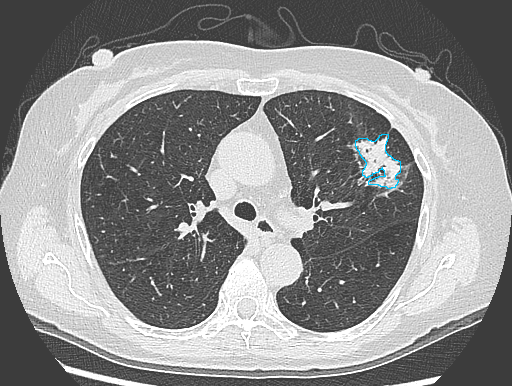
CT of the lungs, transverse slice through the upper lungs, lung window (level -600, width 1600 HU).
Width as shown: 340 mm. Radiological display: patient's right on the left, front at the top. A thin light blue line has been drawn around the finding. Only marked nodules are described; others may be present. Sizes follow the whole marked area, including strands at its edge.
Lobulated or irregular solid mass in the left upper lobe, about 40 by 30 mm.